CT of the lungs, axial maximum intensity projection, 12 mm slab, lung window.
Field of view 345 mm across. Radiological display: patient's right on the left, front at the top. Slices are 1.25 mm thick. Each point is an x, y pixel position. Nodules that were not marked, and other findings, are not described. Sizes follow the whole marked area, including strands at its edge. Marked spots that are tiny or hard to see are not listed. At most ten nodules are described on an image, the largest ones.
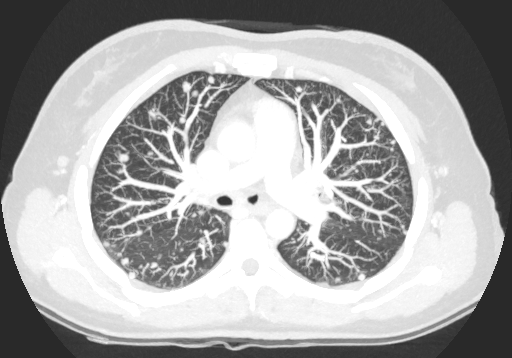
On this image: Numerous pulmonary nodules are seen on this projection. (1) Irregular nodule or cluster of touching nodules, 16 by 8 mm, in the right lung, at (124, 158). (2) Nodule, 7 mm, in the mid zone of the right lung, posterior, at (125, 262). (3) Irregular nodule or cluster of touching nodules, 10 by 6 mm, in the right lung, at (132, 219). (4) 10 by 6 mm nodule in the right lung, anteriorly, at (152, 114). (5) 6 mm nodule in the right lung, anterior, at (170, 132). (6) 15 by 10 mm irregular nodule or cluster of touching nodules in the right lung, anteriorly, at (186, 86). (7) 7 mm nodule in the right lung, anteriorly, at (211, 79). (8) Nodule, 6 mm, in the left mid lung, anterior, at (299, 89). (9) Irregular nodule or cluster of touching nodules, 10 by 6 mm, in the left lung, anteriorly, at (369, 121). (10) 9 by 4 mm irregular nodule or cluster of touching nodules in the left lung, posteriorly, at (402, 226).
IMPRESSION: Multiple pulmonary nodules in both lungs, up to 16 mm here.